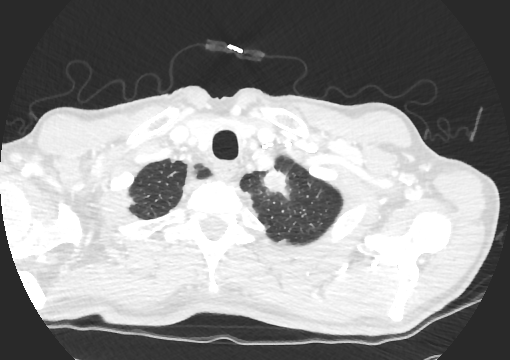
CT of the lungs, transverse slice, lung window settings.
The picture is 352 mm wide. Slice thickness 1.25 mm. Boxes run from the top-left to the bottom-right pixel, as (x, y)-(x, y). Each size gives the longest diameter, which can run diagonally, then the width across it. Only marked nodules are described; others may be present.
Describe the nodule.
There is a lobulated or irregular solid nodule in the left upper lobe, abutting the mediastinal or hilar structures, measuring about 25 by 16 mm.
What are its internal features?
It is of uniform soft-tissue density and hides the vessels within it.
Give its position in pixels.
It lies within (264, 168)-(289, 200).